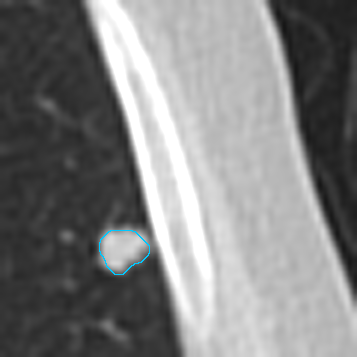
CT of the chest, enlarged axial image, lung window settings.
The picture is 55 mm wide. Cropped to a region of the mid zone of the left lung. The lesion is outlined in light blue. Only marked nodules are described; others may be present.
Findings: There is a solid nodule in the left mid lung, in contact with the chest wall pleura, measuring about 7 mm. It is of uniform soft-tissue density and hides the vessels within it.
Impression: Solid nodule in the left mid lung, mean diameter 7 mm.